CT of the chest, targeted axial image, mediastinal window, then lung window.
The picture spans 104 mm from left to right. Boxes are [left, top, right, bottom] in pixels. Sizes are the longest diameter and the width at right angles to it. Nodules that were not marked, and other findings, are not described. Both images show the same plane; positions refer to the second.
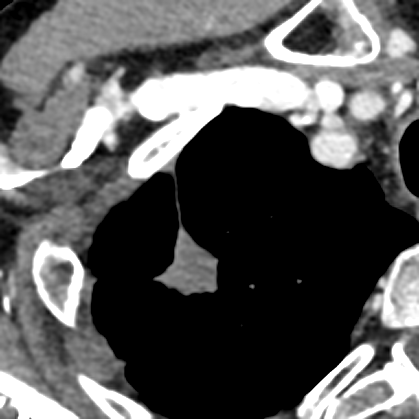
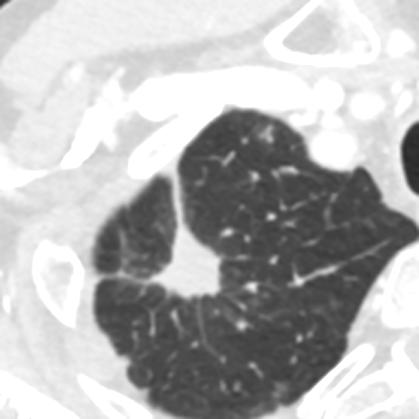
On this image: There is a solid nodule in the lung, measuring about 19 x 17 mm. It is dense throughout, with no ground-glass part. On the soft-tissue window it remains visible, about 40 HU. Its bounding box is [152, 228, 218, 296].
IMPRESSION: 19 mm solid nodule in the lung.